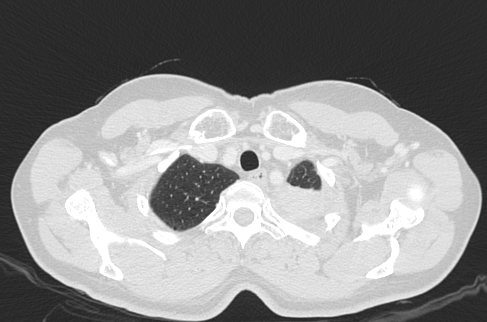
CT of the lungs, six axial slices from top to bottom, lung window (level -500, width 1500 HU).
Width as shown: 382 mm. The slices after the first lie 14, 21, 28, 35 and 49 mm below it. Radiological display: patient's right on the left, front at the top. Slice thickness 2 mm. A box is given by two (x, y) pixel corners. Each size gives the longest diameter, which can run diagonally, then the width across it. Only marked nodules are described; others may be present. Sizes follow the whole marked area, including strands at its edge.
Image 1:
This slice shows an irregular solid lung mass of about 48 x 36 mm in the left apical lung. Position: (277, 179)-(337, 222).
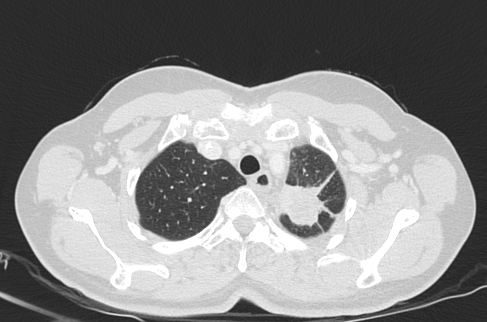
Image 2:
The lung mass measures about 40 x 35 mm here. Position: (275, 183)-(323, 225).
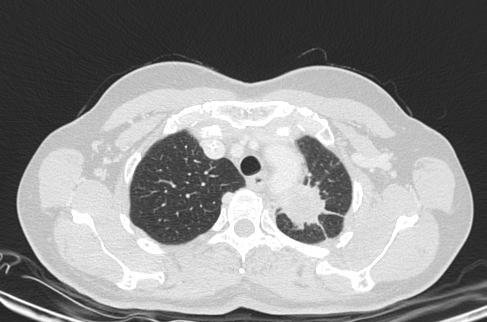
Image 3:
At this level it is about 37 x 33 mm. Location on the image: (279, 183)-(324, 226).
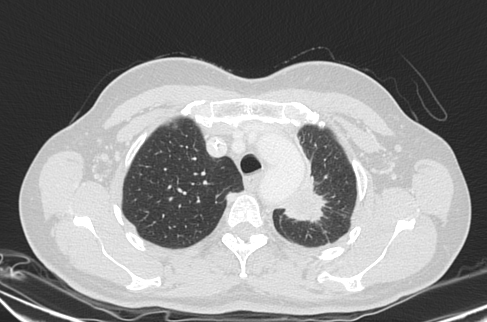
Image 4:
The lung mass measures about 40 x 32 mm here. Position: (281, 170)-(323, 220).
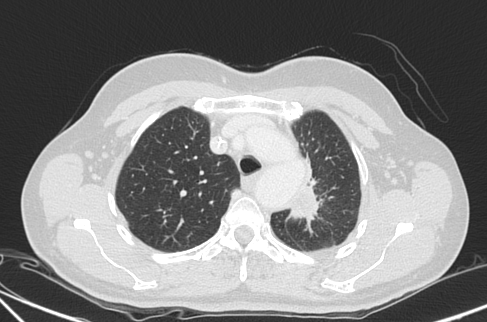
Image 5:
The lung mass measures about 27 x 23 mm here. It is larger on the slices above. Position: (290, 187)-(316, 219).
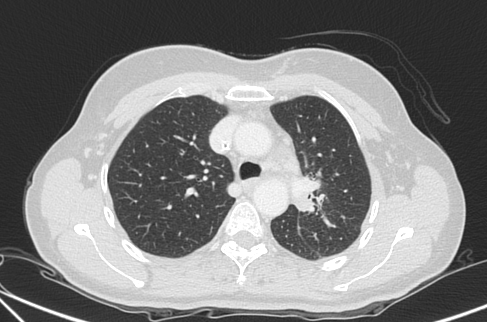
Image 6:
About 17 x 14 mm here. It is larger on the slices above. Position: (292, 193)-(312, 209).
Impression: Solid lung mass in the left apical lung, up to 48 mm on these images.